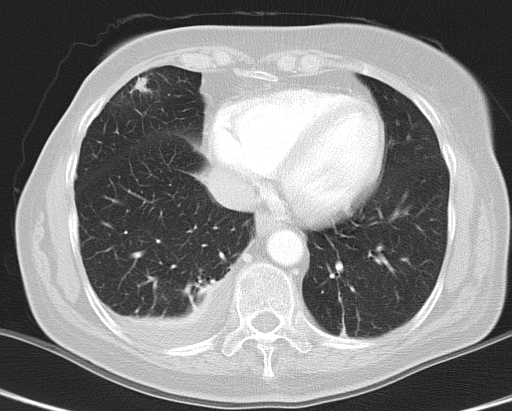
Chest CT, contrast-enhanced, six axial slices from top to bottom, lung window settings.
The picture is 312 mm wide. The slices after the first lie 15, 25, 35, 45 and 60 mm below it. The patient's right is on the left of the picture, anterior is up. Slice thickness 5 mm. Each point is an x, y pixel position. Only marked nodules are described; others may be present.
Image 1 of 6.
Pulmonary nodule in the right basal zone, anterior, close to the pleura, about 1.0 x 0.9 cm. It lies at (140, 86).
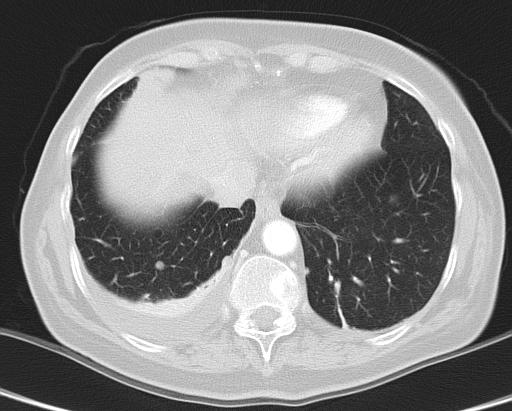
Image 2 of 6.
Three nodules are seen on this slice. (1) 0.6 x 0.6 cm pulmonary nodule in the right basal lung, posteriorly, surrounded by aerated lung, at (159, 266). (2) Pulmonary nodule, 0.7 x 0.4 cm, in the right basal lung, posteriorly, at (226, 260). (3) 0.4 x 0.4 cm pulmonary nodule in the left basal lung, posteriorly, at (307, 271).
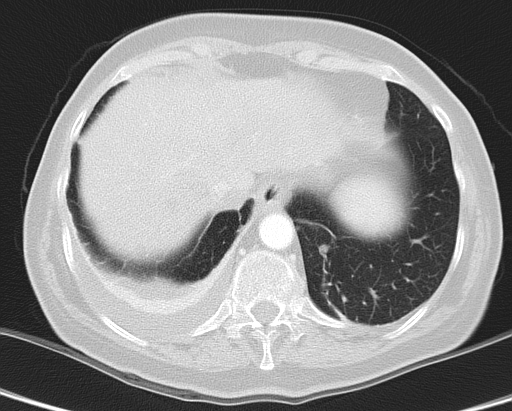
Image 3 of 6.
Pulmonary nodule in the left basal lung, surrounded by aerated lung, about 0.8 x 0.6 cm. Location on the image: (324, 248).
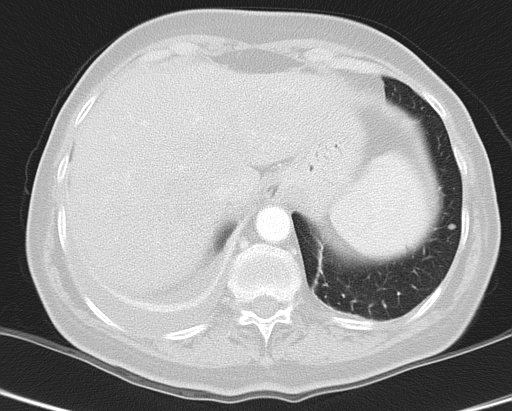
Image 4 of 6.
Pulmonary nodule in the left basal zone, subpleural, about 0.6 x 0.4 cm. Distance to the pleura is about 2 mm. It lies at (451, 226).
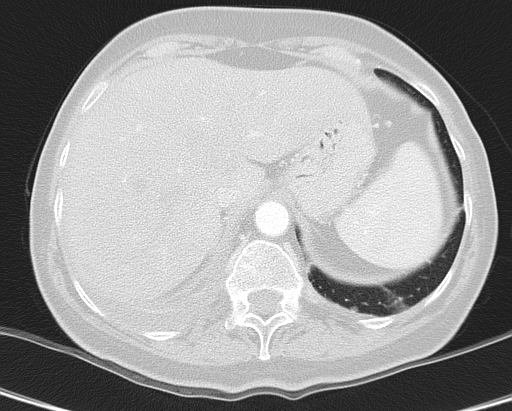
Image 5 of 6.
Pulmonary nodule in the basal zone of the left lung, posteriorly, in contact with the chest wall pleura, about 0.5 x 0.4 cm. Location on the image: (354, 308).
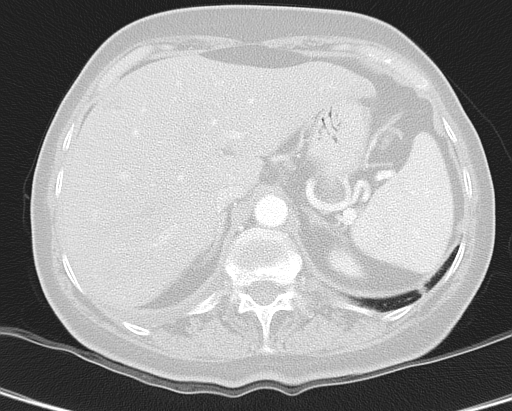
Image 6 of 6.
This slice shows an oval pulmonary nodule of about 0.8 x 0.5 cm in the basal zone of the left lung, abutting the pleura. Location on the image: (423, 290).
Conclusion: These slices show multiple nodules in both lungs.